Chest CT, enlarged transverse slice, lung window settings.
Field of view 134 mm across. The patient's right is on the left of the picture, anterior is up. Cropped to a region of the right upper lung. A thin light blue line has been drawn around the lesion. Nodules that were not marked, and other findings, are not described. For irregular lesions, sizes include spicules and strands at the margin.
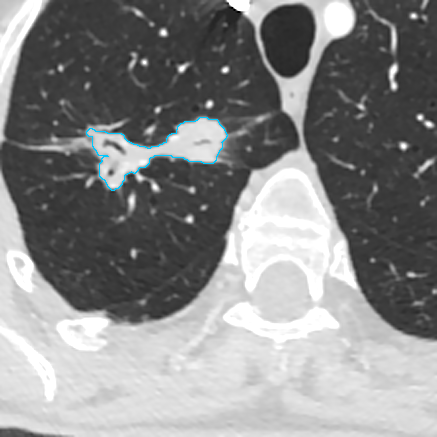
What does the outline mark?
There is a solid mass in the upper zone of the right lung, away from the chest wall, measuring about 42 by 22 mm.